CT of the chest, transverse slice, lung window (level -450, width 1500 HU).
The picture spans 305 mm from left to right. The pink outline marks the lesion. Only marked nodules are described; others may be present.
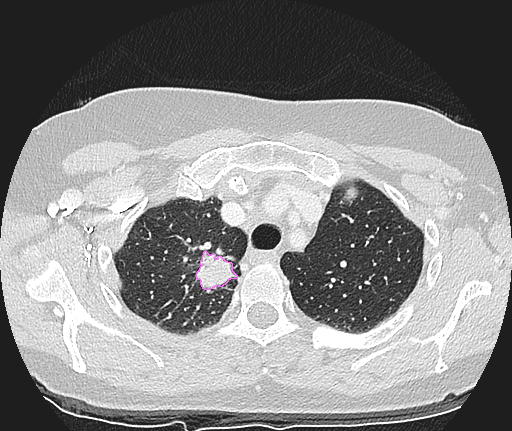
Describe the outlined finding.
Irregularly shaped solid nodule in the right upper lobe, about 24 by 21 mm.